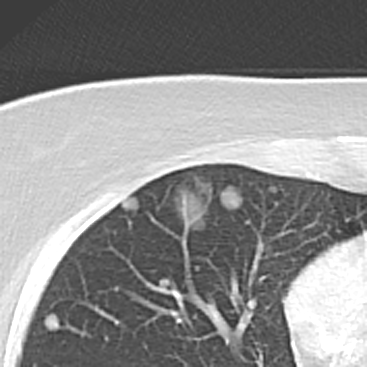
CT of the chest, axial slice, magnified, lung window (level -600, width 1600 HU).
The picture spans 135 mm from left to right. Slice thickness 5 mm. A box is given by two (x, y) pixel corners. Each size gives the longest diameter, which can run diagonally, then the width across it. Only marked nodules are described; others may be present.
- Findings: This slice shows five pulmonary nodules. (1) Nodule, 7 mm, peripheral, within (46, 315)-(61, 333). (2) Nodule, 7 mm, against the costal pleura, within (122, 197)-(140, 212). (3) 19 by 14 mm solid nodule, within (176, 178)-(213, 229). (4) 10 by 9 mm nodule, peripheral, within (218, 187)-(244, 210). (5) Nodule, 4 mm, peripheral, within (268, 187)-(279, 194).